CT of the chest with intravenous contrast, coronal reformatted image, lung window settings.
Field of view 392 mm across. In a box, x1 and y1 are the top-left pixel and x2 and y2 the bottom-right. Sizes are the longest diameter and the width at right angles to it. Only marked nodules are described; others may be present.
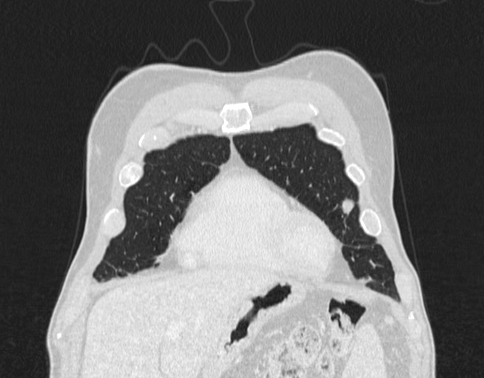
FINDINGS: A solid nodule is seen in the mid zone of the left lung; it measures about 13 by 11 mm on this plane. It is of uniform soft-tissue density and hides the vessels within it. Location on the image: x1=342 y1=198 x2=354 y2=213.
IMPRESSION: Left mid zone: solid nodule, 13 mm.